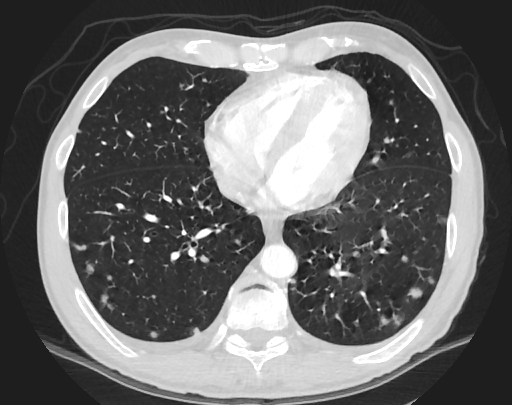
Thoracic CT with intravenous contrast, axial image at the level of the lower lung zones, lung window settings.
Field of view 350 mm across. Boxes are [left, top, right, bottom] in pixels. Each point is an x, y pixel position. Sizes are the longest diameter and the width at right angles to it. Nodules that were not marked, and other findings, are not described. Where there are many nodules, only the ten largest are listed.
Description: Numerous pulmonary nodules are seen on this slice. (1) Lung nodule, 8 mm, in the right lower lung, posterior, within [86, 264, 94, 274]. (2) 13 x 6 mm cluster of touching nodules or irregular nodule in the lower zone of the right lung, posterior, within [101, 294, 113, 309]. (3) 5 mm lung nodule in the lower zone of the right lung, posterior, within [151, 331, 157, 337]. (4) Lung nodule, 5 mm, in the right lower lung, posterior, at (196, 331). (5) 6 mm lung nodule in the right lower zone, within [201, 255, 208, 263]. (6) 6 x 4 mm lung nodule in the left lower lung, within [371, 157, 378, 162]. (7) Lung nodule, 6 mm, in the lower zone of the left lung, posterior, subpleural, within [382, 316, 388, 325]. (8) 5 mm lung nodule in the lower zone of the left lung, surrounded by aerated lung, at (387, 139). (9) Lung nodule, 8 mm, in the left lower zone, posterior, within [412, 288, 422, 297]. (10) 5 mm lung nodule in the left lower zone, posteriorly, at (431, 280).
IMPRESSION: Multiple pulmonary nodules in both lungs, up to 13 mm here.